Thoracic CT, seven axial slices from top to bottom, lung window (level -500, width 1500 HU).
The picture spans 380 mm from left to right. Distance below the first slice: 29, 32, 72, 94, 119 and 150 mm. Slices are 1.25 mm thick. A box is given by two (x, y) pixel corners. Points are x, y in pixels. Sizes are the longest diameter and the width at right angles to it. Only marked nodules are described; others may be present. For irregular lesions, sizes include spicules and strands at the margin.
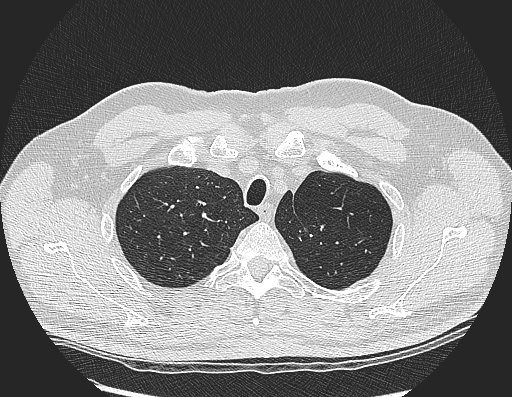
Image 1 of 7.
No marked nodule on this slice.
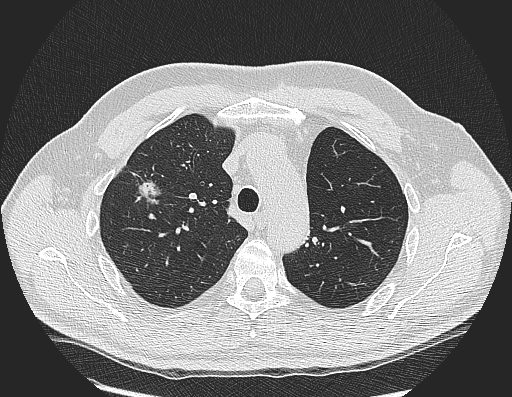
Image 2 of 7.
Solid lung nodule in the right upper lobe, about 1.9 x 1.2 cm. It is larger on the slices below. It lies within (140, 184)-(160, 204).
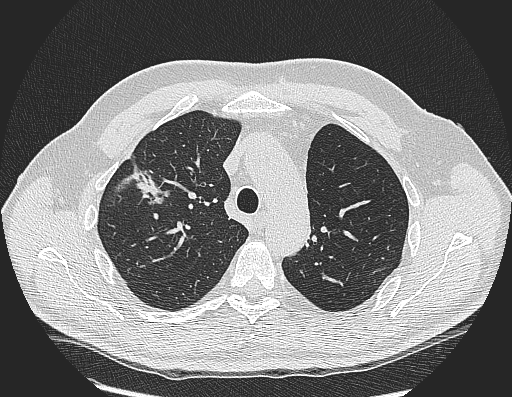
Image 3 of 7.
This slice shows a solid lung nodule of about 3.0 x 1.4 cm in the right upper lobe. It is larger on the slices below. Location on the image: (134, 175)-(169, 204).
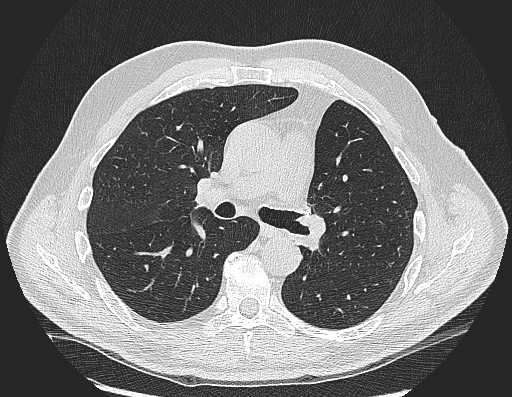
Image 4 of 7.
No nodule is recorded at this level.
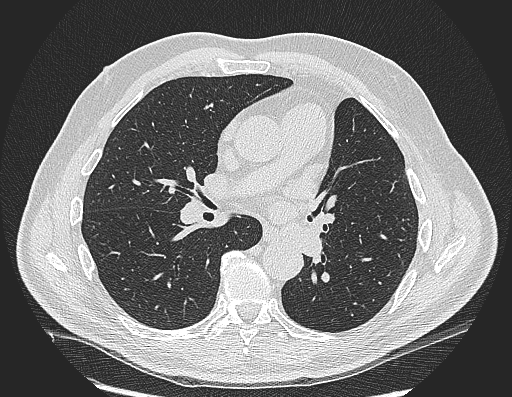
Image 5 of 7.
No nodule is recorded at this level.
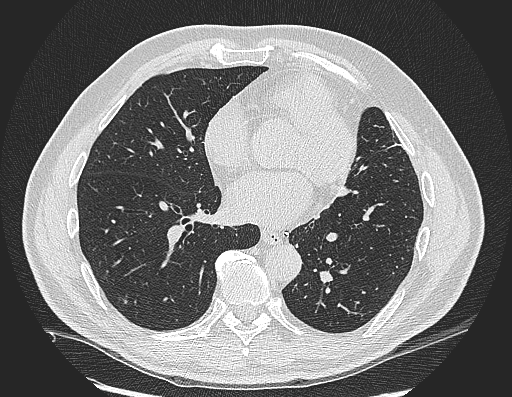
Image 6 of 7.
This slice shows a lung nodule of about 0.2 x 0.2 cm in the right lung, posterior. It is larger on the slices below. Location on the image: (126, 302).
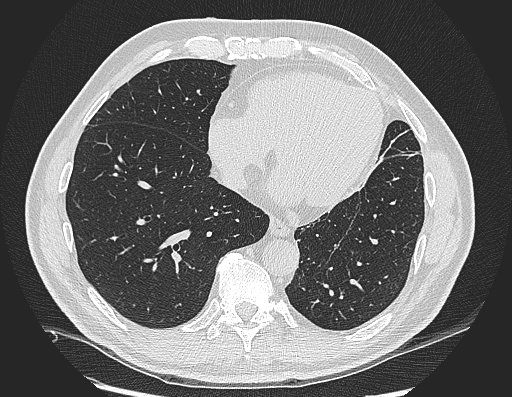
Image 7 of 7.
No nodule is recorded at this level.
Conclusion: These slices show two nodules in the right lung.